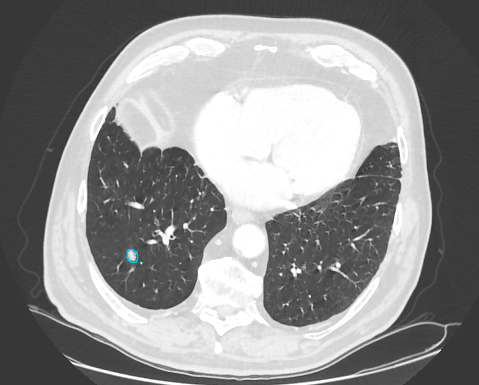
Thoracic CT, contrast-enhanced, axial slice, lung window settings.
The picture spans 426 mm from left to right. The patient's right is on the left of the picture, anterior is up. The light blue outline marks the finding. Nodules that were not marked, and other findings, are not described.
Findings: Solid pulmonary nodule in the right lower zone, posteriorly, away from the chest wall, about 12 x 8 mm.
Impression: 12 mm solid pulmonary nodule in the right lower lung.